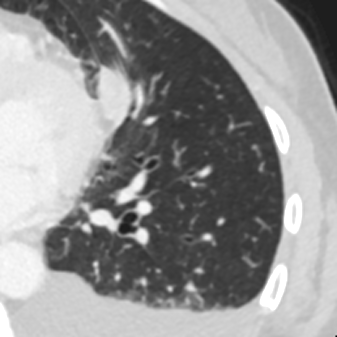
CT of the lungs, axial image, magnified, lung window.
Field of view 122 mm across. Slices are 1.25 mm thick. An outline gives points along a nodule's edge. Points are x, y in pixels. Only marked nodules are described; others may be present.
Findings: A solid mass is seen in the lung; it measures about 23 x 13 mm on this slice. It is larger on the slices above. Its edge follows (104, 66) (100, 75) (99, 101) (105, 118) (115, 127) (120, 127) (130, 106) (132, 90) (122, 73).